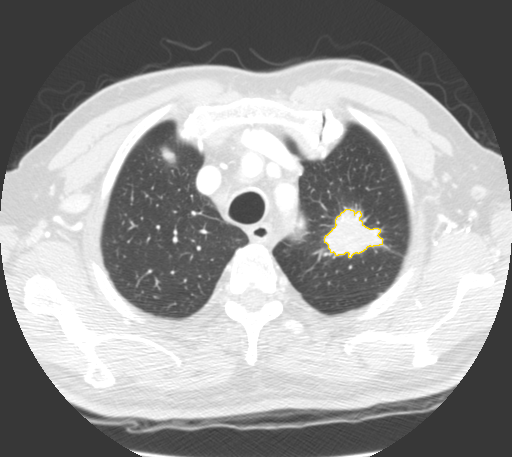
Thoracic CT, axial image, lung window.
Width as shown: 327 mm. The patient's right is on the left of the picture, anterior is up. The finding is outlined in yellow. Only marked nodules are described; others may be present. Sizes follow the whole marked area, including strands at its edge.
A solid mass is seen in the left upper lobe; it measures about 3.6 x 3.0 cm on this slice.